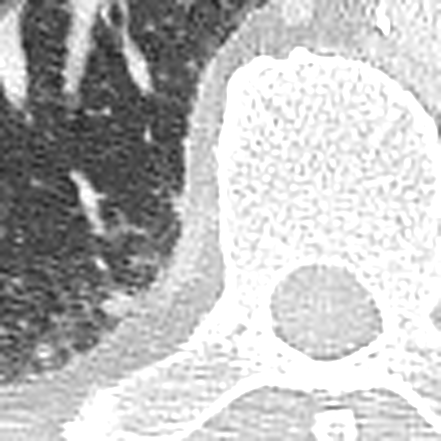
Thoracic CT, magnified axial image, lung window (level -500, width 1500 HU).
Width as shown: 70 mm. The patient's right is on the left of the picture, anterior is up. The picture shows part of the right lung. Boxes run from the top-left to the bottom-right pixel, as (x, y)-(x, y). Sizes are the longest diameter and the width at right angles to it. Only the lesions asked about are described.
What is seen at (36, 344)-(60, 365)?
Nodule in the right lung, about 4 mm.
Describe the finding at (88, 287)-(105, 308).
Nodule in the right lung, about 4 mm.